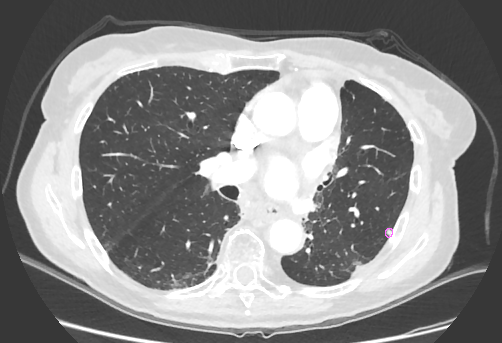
CT of the lungs, axial image, lung window settings.
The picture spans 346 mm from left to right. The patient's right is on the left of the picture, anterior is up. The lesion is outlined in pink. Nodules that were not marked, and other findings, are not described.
Description: A lung nodule is seen in the mid zone of the left lung, posterior, against the costal pleura; it measures about 0.5 x 0.4 cm on this slice.
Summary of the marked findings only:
0.5 cm lung nodule in the left mid zone.